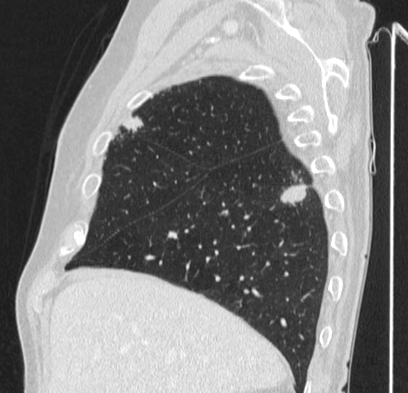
CT of the chest, contrast-enhanced, sagittal reformatted image, lung window.
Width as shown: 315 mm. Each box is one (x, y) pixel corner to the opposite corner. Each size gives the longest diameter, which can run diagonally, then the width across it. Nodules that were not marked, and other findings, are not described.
Two nodules are seen on this plane. (1) Solid nodule, 16 x 13 mm, in the upper lobe, anteriorly, within (124, 117) to (143, 131). (2) Solid mass, 23 x 15 mm, in the mid lung, posteriorly, within (280, 179) to (306, 205).